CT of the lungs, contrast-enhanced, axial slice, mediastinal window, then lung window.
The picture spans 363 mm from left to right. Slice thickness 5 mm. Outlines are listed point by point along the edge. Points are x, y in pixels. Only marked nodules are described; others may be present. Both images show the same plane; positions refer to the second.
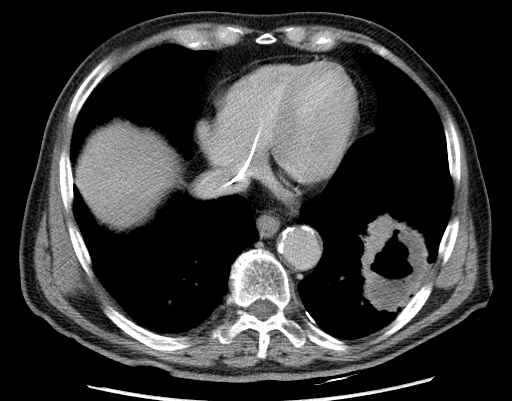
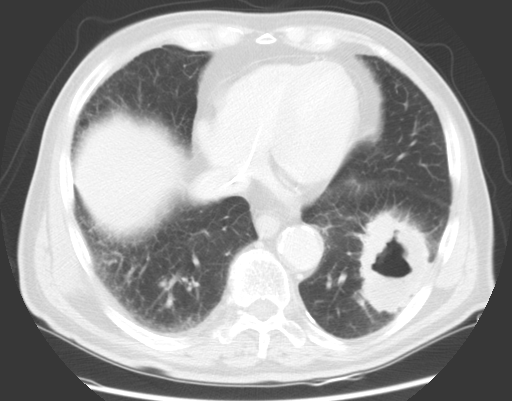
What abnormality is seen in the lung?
Cavitating mass in the basal zone of the left lung, posteriorly, in contact with the chest wall pleura, about 76 by 57 mm.
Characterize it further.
It contains an air-filled cavity.
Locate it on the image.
Its edge follows 398,208 383,210 359,233 362,254 358,260 359,295 355,300 360,306 367,305 378,313 397,313 424,283 435,260 429,255 426,232 408,212.